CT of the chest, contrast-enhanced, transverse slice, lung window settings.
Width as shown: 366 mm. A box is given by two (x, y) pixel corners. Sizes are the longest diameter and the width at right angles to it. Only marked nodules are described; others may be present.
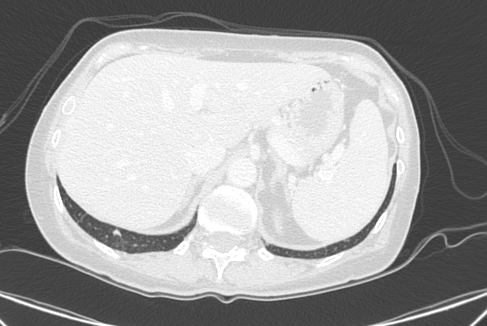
FINDINGS: A lung nodule is seen in the right basal lung, subpleural; it measures about 5 mm on this slice. Its bounding box is (113, 230)-(119, 235).
Conclusion: Lung nodule in the right basal lung, mean diameter 5 mm.